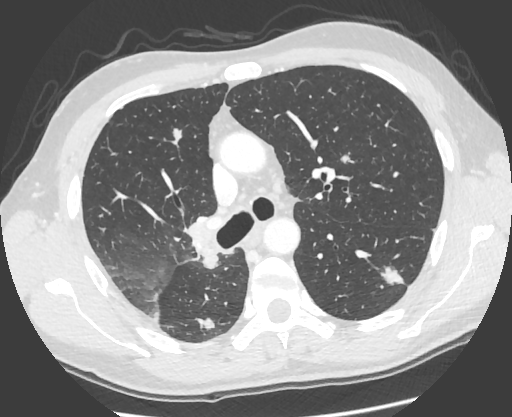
Thoracic CT, axial image, lung window settings.
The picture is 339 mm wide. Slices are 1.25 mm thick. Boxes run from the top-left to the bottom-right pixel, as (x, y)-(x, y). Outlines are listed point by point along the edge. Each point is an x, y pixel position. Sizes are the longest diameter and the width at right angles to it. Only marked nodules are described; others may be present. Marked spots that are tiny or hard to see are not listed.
On this image: This slice shows at least four nodules. (1) 0.7 x 0.7 cm nodule in the right lung, anteriorly, away from the chest wall, within (174, 128)-(184, 138). (2) Nodule, 0.6 x 0.5 cm, in the right lung, posteriorly, within (206, 320)-(213, 328). (3) 0.5 x 0.4 cm nodule in the left lung, within (342, 156)-(348, 162). (4) 1.3 x 1.0 cm solid nodule in the left lung, posterior, outline (388, 267) (385, 273) (385, 280) (401, 281) (401, 275).
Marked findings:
Multiple pulmonary nodules in both lungs, up to 1.3 cm here.